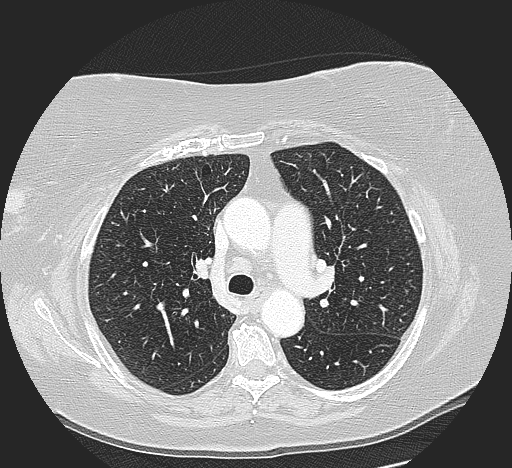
CT of the lungs, seven axial slices from top to bottom, lung window (level -500, width 1500 HU).
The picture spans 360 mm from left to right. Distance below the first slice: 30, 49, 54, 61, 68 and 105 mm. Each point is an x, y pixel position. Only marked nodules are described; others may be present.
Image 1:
No nodule is recorded at this level.
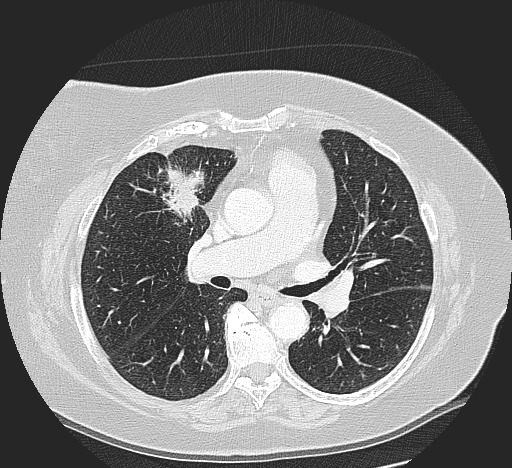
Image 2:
There is a solid mass in the mid zone of the right lung, anteriorly, measuring about 33 x 28 mm. It lies at (183, 199).
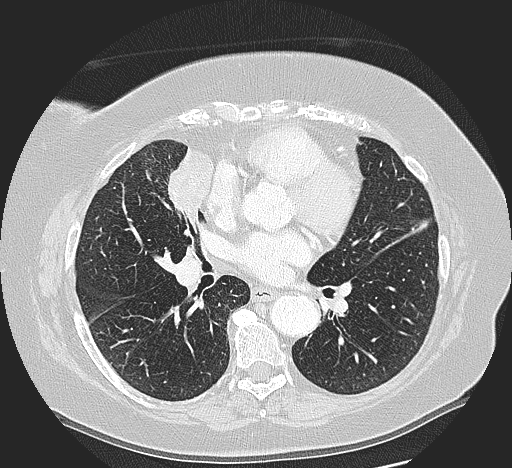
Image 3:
This slice shows a solid mass of about 51 x 34 mm in the right mid zone, anteriorly, against the mediastinum or hilum. Location on the image: (190, 184).
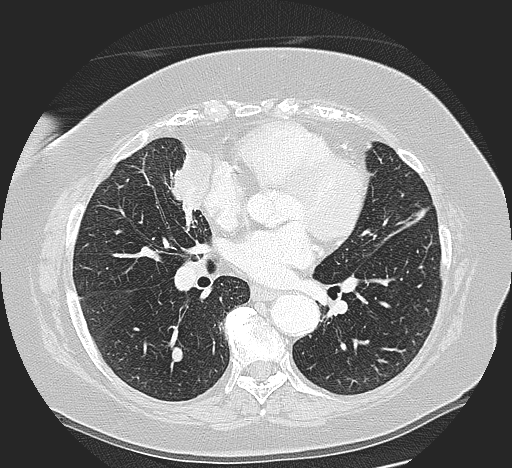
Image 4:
This slice shows two pulmonary lesions. (1) 10 x 8 mm solid nodule in the right lung, posterior, surrounded by aerated lung, at (177, 355). (2) 44 x 29 mm solid mass in the mid zone of the right lung, anterior, at (192, 184).
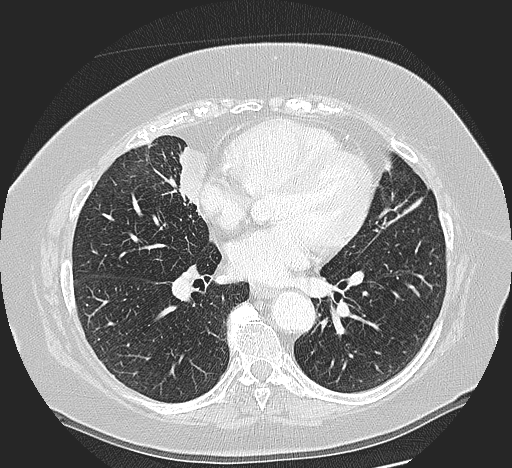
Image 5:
A solid mass is seen in the right mid lung, anteriorly; it measures about 39 x 22 mm on this slice. It lies at (195, 164).
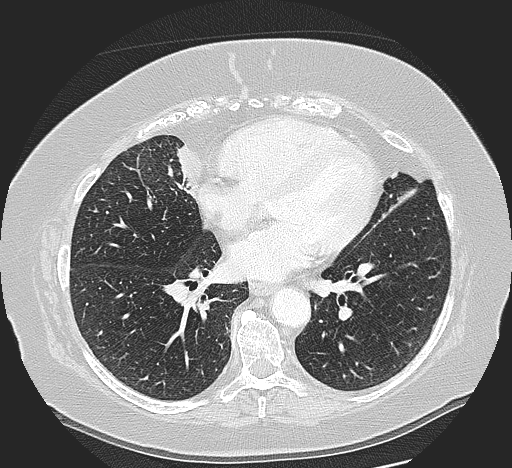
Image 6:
Solid mass in the right mid zone, anterior, about 36 x 17 mm. Location on the image: (191, 165).
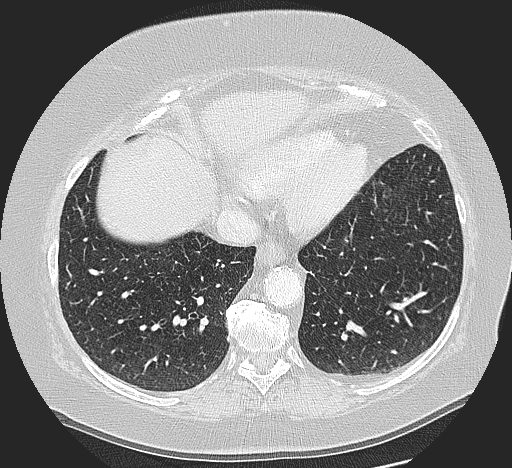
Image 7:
No nodule is marked on this slice.
Summary: Two lesions are seen on these slices in the right lung.